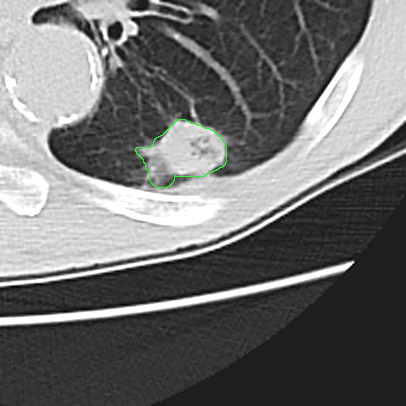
Chest CT, targeted axial slice, lung window.
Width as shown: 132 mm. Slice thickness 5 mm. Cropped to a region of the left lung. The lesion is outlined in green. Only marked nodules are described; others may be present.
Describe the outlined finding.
This slice shows a mass of about 2.9 x 2.2 cm in the left lung, abutting the pleura.